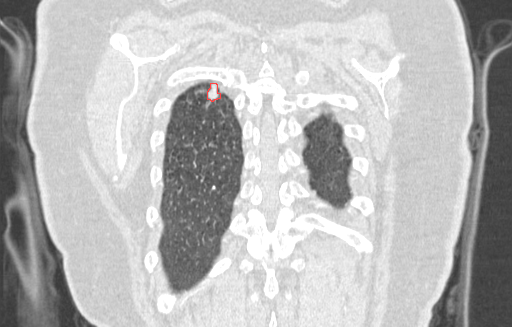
CT of the chest, coronal reformat, lung window settings.
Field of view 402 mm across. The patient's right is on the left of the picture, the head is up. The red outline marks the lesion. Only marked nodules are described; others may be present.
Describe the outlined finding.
A lobulated or irregular solid nodule is seen in the right upper lung; it measures about 1.3 x 1.0 cm on this plane.
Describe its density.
It is of uniform soft-tissue density and hides the vessels within it.